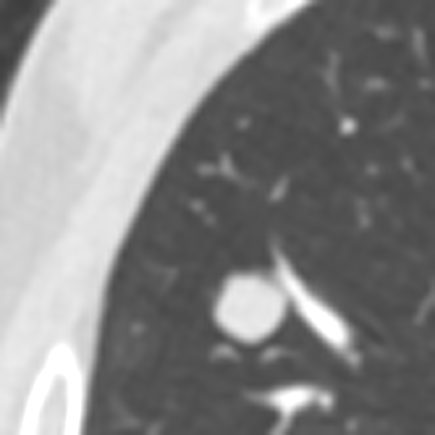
Thoracic CT, targeted transverse slice, lung window.
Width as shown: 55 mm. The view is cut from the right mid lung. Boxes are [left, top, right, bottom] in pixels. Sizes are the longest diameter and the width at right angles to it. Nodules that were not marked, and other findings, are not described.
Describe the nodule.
A solid pulmonary nodule is seen in the mid zone of the right lung; it measures about 10 x 10 mm on this slice.
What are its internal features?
It is dense throughout, with no ground-glass part.
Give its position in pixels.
Its bounding box is [210, 273, 287, 345].